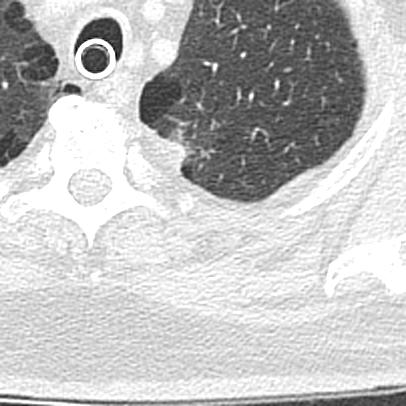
CT of the lungs, axial image, magnified, lung window (level -600, width 1500 HU).
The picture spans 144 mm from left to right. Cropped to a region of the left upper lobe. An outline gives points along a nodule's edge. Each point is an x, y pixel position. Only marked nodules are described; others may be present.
Description: A solid pulmonary nodule is seen in the left upper lobe; it measures about 20 by 8 mm on this slice. Its outline runs through 147,126 163,155 179,171 185,150 178,143 164,139 157,131.